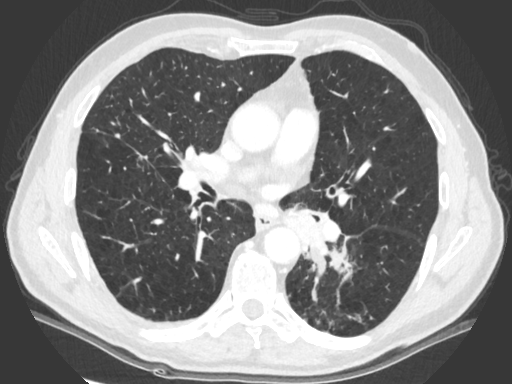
CT of the chest, contrast-enhanced, an overview slice, then enlarged views.
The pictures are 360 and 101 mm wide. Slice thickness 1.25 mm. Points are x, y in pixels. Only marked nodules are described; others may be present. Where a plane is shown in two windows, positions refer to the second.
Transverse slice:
At least two nodules are seen on this slice. (1) Solid lesion, 19 by 8 mm, in the left mid zone, posterior, against the mediastinum or hilum, at (317, 257). (2) 12 by 10 mm cluster of touching nodules or irregular nodule in the left mid zone, posterior, at (337, 258).
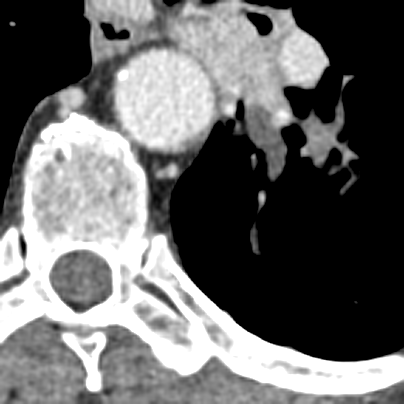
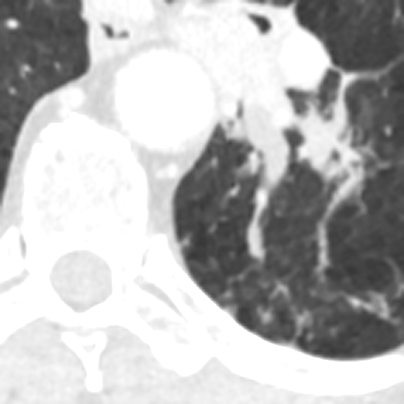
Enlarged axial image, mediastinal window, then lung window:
This slice shows two pulmonary nodules. (1) Solid lesion, 19 by 8 mm, in the mid zone of the left lung, against the mediastinum or hilum, at (264, 134). (2) 12 by 10 mm solid lesion in the left lung, at (321, 137).
Summary: Multiple pulmonary nodules in the left lung.